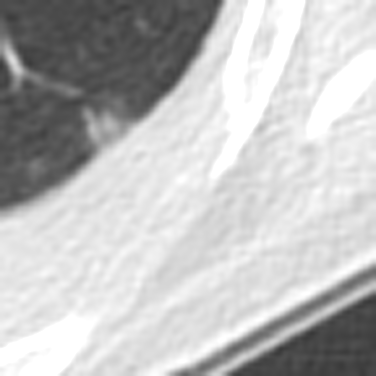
Thoracic CT, series of four magnified axial images, cranial to caudal, lung window settings.
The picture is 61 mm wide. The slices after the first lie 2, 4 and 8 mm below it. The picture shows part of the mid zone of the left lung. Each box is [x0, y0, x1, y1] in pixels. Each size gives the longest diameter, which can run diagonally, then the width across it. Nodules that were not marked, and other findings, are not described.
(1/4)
Solid nodule in the mid zone of the left lung, about 7 mm. It is larger on the slices below. Location on the image: [84, 115, 124, 149].
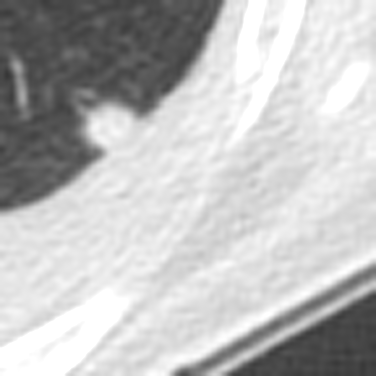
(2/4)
This slice shows a solid nodule of about 9 mm in the left mid lung. Its bounding box is [89, 104, 140, 150].
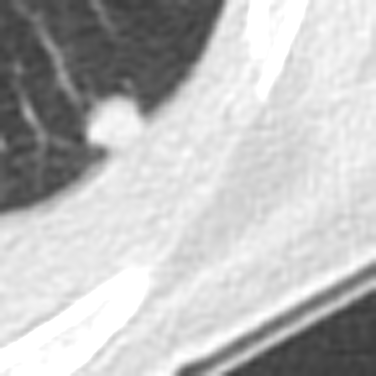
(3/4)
This slice shows a solid nodule of about 10 by 8 mm in the mid zone of the left lung, in contact with the chest wall pleura. It is of uniform soft-tissue density and hides the vessels within it. It lies within [89, 99, 145, 150].
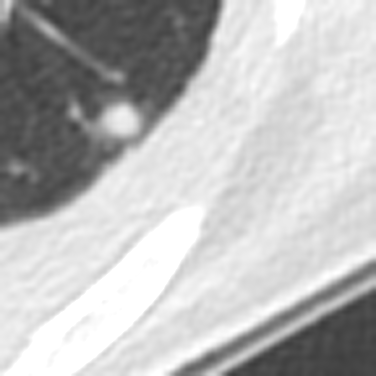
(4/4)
Solid nodule in the mid zone of the left lung, about 7 mm. It lies within [104, 105, 145, 145].
Impression: Solid nodule in the mid zone of the left lung, up to 10 mm on these images.